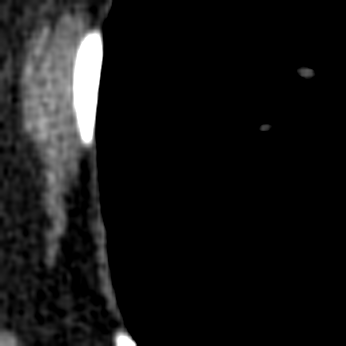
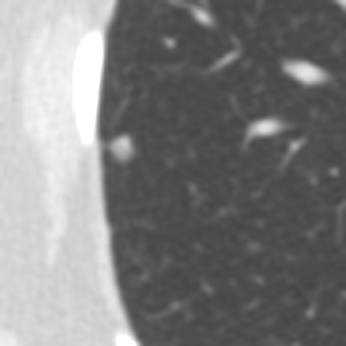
CT of the lungs, one lung nodule in several planes.
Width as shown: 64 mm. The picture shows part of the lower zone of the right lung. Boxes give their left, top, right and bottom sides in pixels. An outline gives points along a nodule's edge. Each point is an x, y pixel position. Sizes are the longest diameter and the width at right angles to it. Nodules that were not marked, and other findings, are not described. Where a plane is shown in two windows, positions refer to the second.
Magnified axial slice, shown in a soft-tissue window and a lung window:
This slice shows a lung nodule of about 0.6 x 0.5 cm in the lower zone of the right lung, close to the pleura. Its edge follows (115, 138) (111, 152) (122, 163) (131, 164) (137, 152) (131, 137).
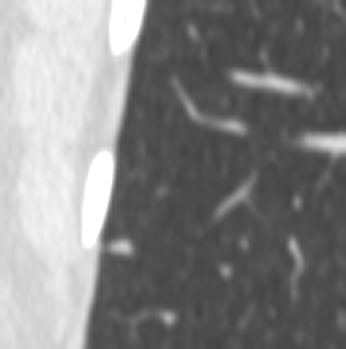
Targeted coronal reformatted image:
This plane shows a lung nodule of about 0.4 x 0.4 cm in the lower zone of the right lung. Location on the image: left=114, top=236, right=134, bottom=257.
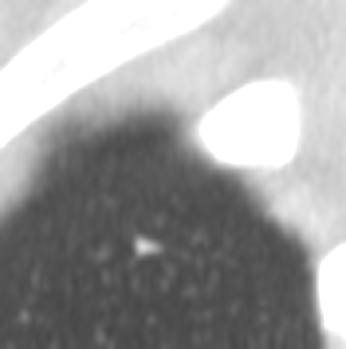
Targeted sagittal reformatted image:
There is a lung nodule in the right lower zone, measuring about 0.6 x 0.5 cm. It lies within left=137, top=236, right=164, bottom=257.
Summary: Lung nodule in the lower zone of the right lung. It has a volume of about 63 mm³ and a craniocaudal extent of 4 mm.